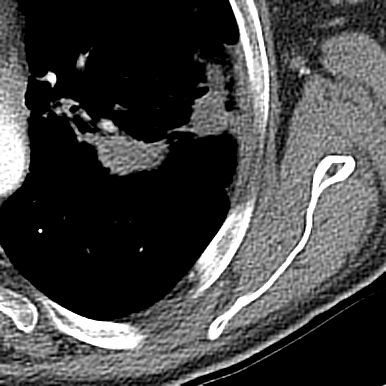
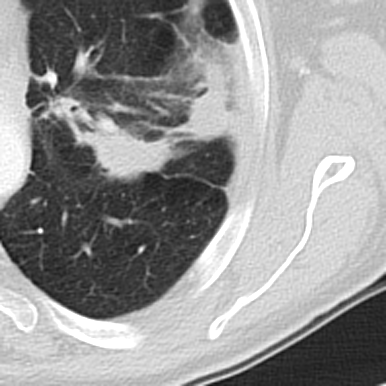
Thoracic CT, enlarged axial image, mediastinal window, then lung window.
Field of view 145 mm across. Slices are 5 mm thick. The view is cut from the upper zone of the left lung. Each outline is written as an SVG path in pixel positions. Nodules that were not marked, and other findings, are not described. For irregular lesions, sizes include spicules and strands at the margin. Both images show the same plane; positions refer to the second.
On this image: There is a solid mass in the left upper zone, measuring about 57 x 27 mm. Its outline runs through M227 86L213 84L159 140L94 135L104 173L121 184L153 174L165 162L174 132H192L205 143L223 139L233 125Z.
Conclusion: 57 mm solid mass in the upper zone of the left lung. A lung mass over 3 cm is treated as cancer until proven otherwise and usually needs PET/CT and tissue sampling.